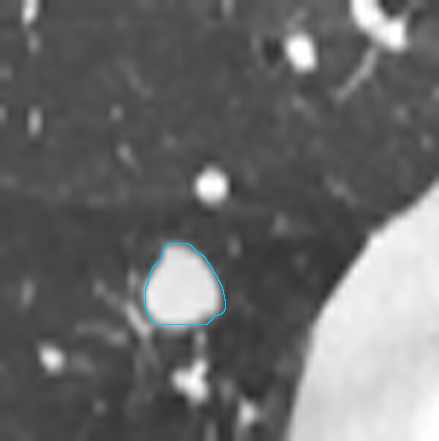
Thoracic CT, coronal reformat, magnified, lung window.
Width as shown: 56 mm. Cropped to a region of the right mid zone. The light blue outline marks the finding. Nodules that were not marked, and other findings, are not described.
On this image: There is a round solid nodule in the right mid zone, measuring about 11 by 10 mm. It is of uniform soft-tissue density and hides the vessels within it.
Conclusion: Mid zone of the right lung: solid nodule, 11 mm.